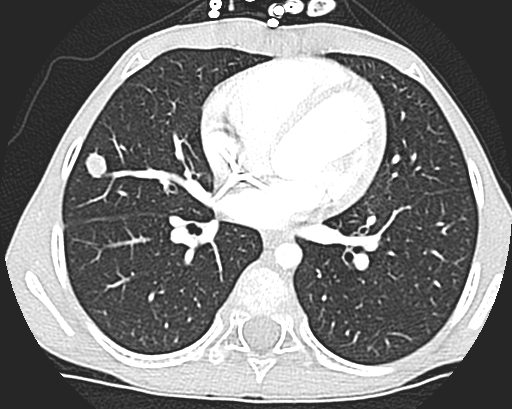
Chest CT, contrast-enhanced, an overview slice, then enlarged views.
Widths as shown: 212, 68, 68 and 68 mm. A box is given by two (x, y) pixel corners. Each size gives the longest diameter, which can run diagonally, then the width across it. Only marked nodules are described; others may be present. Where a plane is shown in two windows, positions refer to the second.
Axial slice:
Solid nodule in the right lung, close to the pleura, about 10 x 8 mm. Position: (85, 153)-(105, 177).
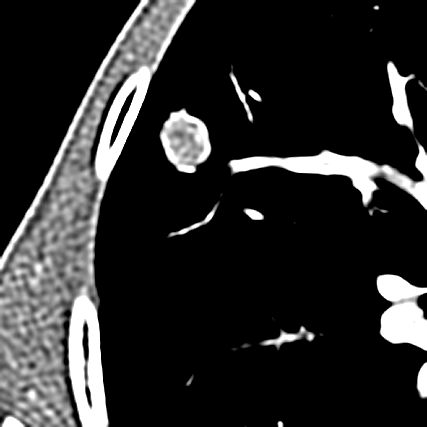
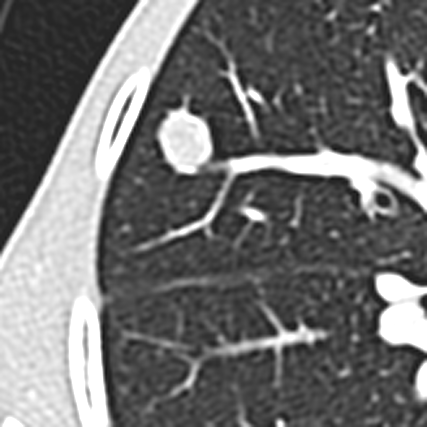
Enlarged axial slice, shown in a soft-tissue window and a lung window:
It measures about 10 x 8 mm on this slice. It lies about 3 mm from the chest wall pleura. Its bounding box is (156, 109)-(210, 173).
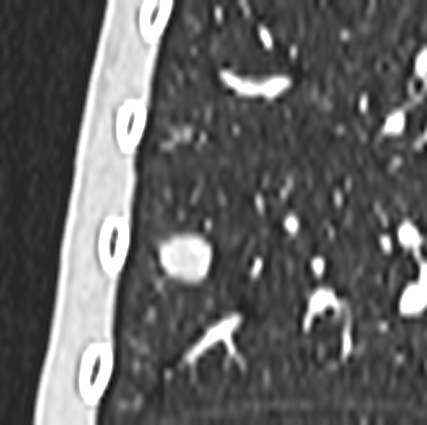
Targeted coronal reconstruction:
About 8 mm here. It lies within (162, 236)-(208, 282).
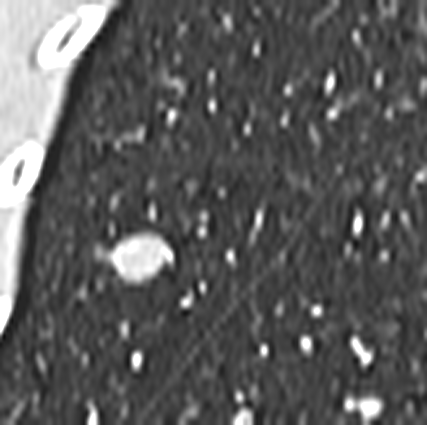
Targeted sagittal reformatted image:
At this level it is about 10 x 8 mm. Location on the image: (112, 236)-(169, 282).
Summary: Solid nodule in the right lung. It measures 10 x 8 mm on its widest slice and 8 mm from top to bottom, volume about 320 mm³.